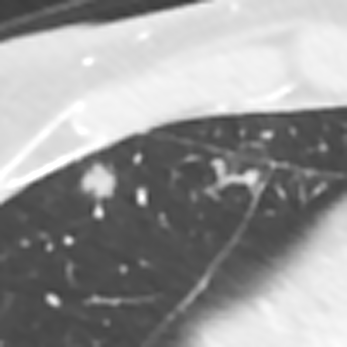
Chest CT, three magnified axial slices from top to bottom, lung window.
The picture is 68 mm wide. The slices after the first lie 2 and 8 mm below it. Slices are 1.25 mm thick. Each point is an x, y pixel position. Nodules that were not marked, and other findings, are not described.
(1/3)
This slice shows a solid nodule of about 7 mm in the lung. This slice passes near its upper edge. It lies at (100, 184).
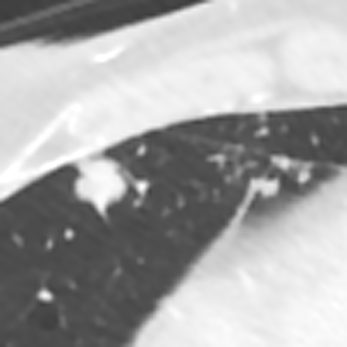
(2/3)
A solid nodule is seen in the lung, against the costal pleura; it measures about 10 x 9 mm on this slice. It is dense throughout, with no ground-glass part.
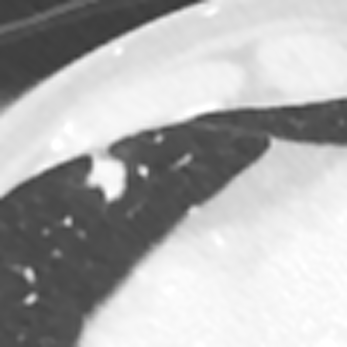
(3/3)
This slice shows a solid nodule of about 9 x 7 mm in the lung. It is larger on the slices above. It lies at (111, 177).
Impression: Solid nodule in the lung, up to 10 mm on these images.